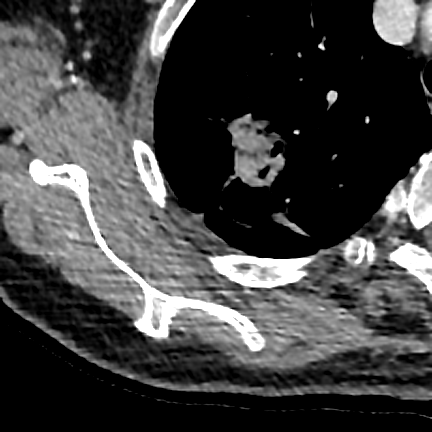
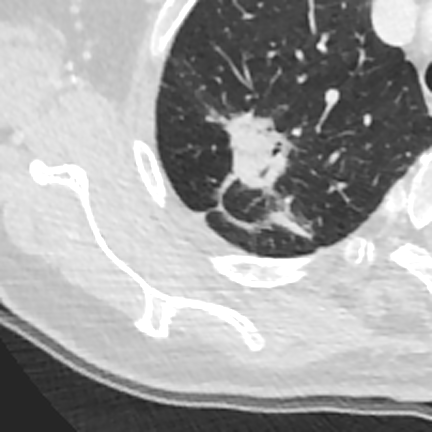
CT of the lungs, one mass in several planes.
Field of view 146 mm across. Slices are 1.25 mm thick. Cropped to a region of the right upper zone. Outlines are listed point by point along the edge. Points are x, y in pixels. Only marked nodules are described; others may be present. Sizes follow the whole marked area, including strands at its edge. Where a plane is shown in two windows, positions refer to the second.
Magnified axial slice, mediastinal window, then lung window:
A lobulated or irregular solid mass is seen in the right upper lung; it measures about 5.5 x 3.6 cm on this slice. Its outline runs through (205, 116) (231, 146) (214, 210) (248, 234) (281, 228) (315, 236) (296, 197) (279, 193) (290, 157) (300, 153) (289, 134) (257, 109).
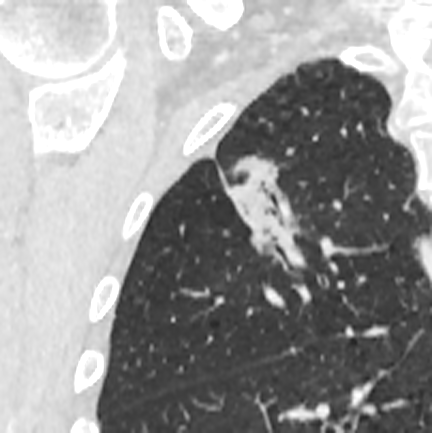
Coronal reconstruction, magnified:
At this level it is about 4.0 x 2.1 cm. Its outline runs through (240, 156) (235, 169) (245, 175) (241, 185) (227, 185) (226, 190) (240, 220) (249, 228) (254, 246) (275, 258) (300, 258) (298, 220) (293, 201) (283, 194) (279, 167) (266, 155).
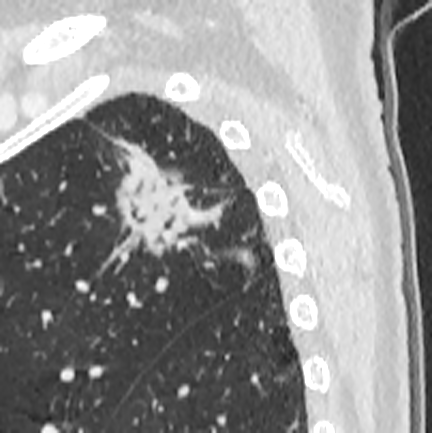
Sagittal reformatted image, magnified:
The mass measures about 4.0 x 3.2 cm here. Its outline runs through (129, 146) (115, 200) (128, 247) (144, 240) (164, 251) (227, 209) (228, 200) (190, 200) (184, 174) (164, 174) (145, 145).
Impression: Solid mass in the right upper zone. It is 5.5 x 3.6 cm at its widest and spans 39 mm craniocaudally.